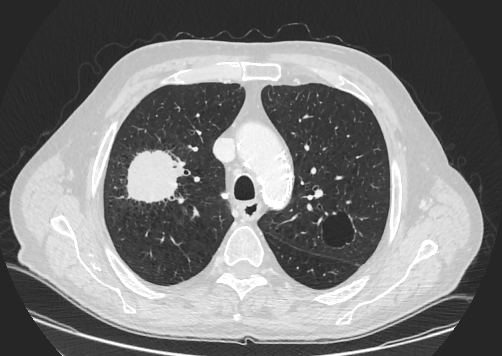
CT of the chest, axial slice, lung window settings.
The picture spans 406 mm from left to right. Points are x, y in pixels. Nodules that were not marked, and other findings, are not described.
This slice shows a solid mass of about 53 x 44 mm in the right upper lobe, away from the chest wall. It is dense throughout, with no ground-glass part. Location on the image: (152, 177).